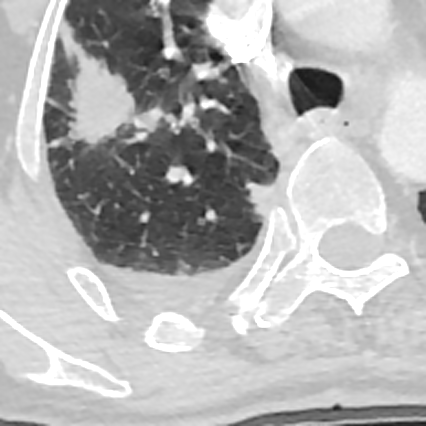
CT of the lungs, six magnified axial slices from top to bottom, lung window settings.
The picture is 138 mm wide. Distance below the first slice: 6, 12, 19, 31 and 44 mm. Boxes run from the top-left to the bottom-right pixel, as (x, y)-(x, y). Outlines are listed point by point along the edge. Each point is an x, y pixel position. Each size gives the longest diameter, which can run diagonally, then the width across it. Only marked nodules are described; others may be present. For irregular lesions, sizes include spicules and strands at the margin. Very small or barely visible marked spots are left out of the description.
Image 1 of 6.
At least two lesions are seen on this slice. (1) 49 by 28 mm irregular mass or group of merging nodules, outline (64, 19) (60, 34) (75, 65) (68, 86) (68, 134) (73, 140) (103, 142) (128, 123) (153, 133) (161, 121) (173, 122) (162, 109) (137, 112) (124, 79) (103, 58) (89, 55). (2) Solid nodule, 13 by 8 mm, within (247, 181)-(270, 218).
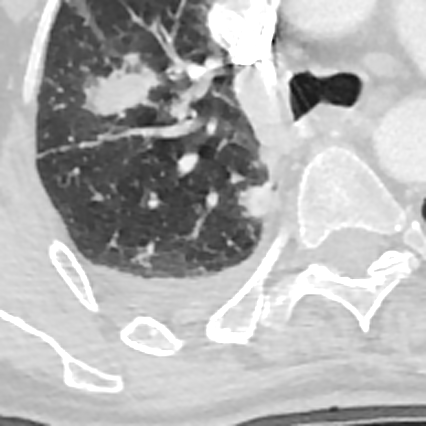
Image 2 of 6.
This slice shows two pulmonary nodules. (1) 26 by 14 mm solid nodule, within (84, 66)-(160, 116). (2) 14 by 11 mm solid nodule, within (238, 181)-(273, 220).
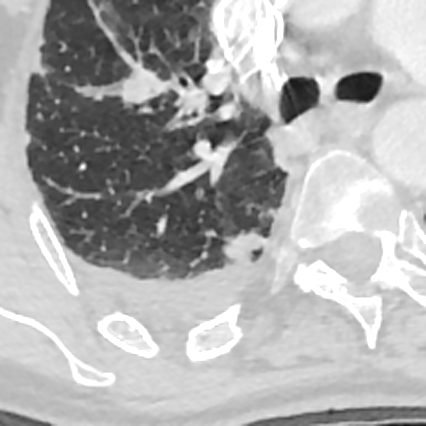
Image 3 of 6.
This slice shows two pulmonary nodules. (1) Solid nodule, 15 by 12 mm, within (121, 68)-(168, 105). (2) 14 by 11 mm solid nodule, within (223, 232)-(264, 264).
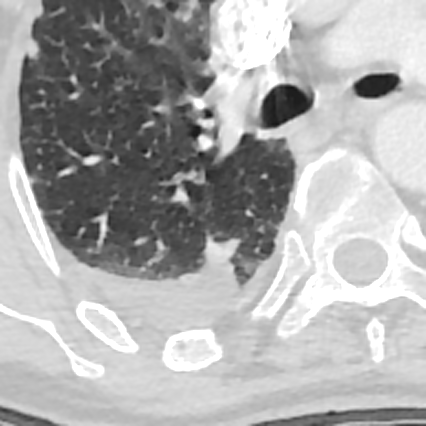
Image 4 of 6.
This slice shows a solid nodule of about 13 by 11 mm in the lung. Location on the image: (203, 237)-(240, 266).
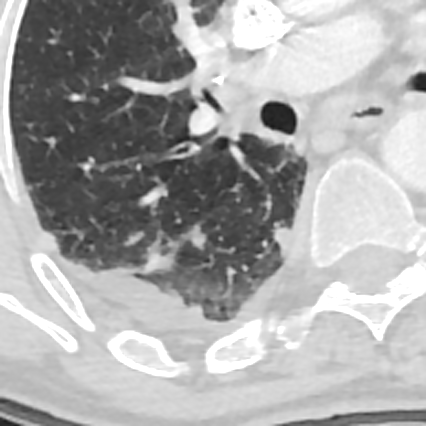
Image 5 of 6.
There are two pulmonary nodules on this slice. (1) 14 by 10 mm solid nodule, within (141, 247)-(178, 277). (2) 10 by 9 mm solid nodule, within (181, 224)-(209, 253).
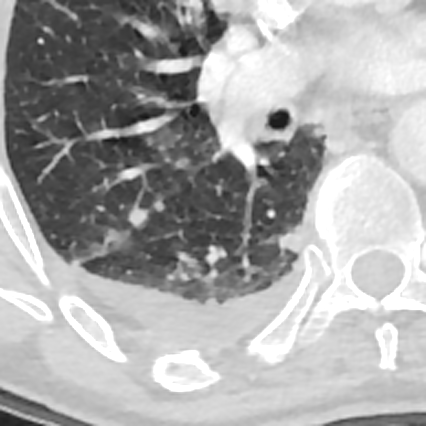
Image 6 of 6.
Solid nodule in the lung, about 7 mm. Position: (130, 210)-(147, 228).
Conclusion: Multiple pulmonary lesions.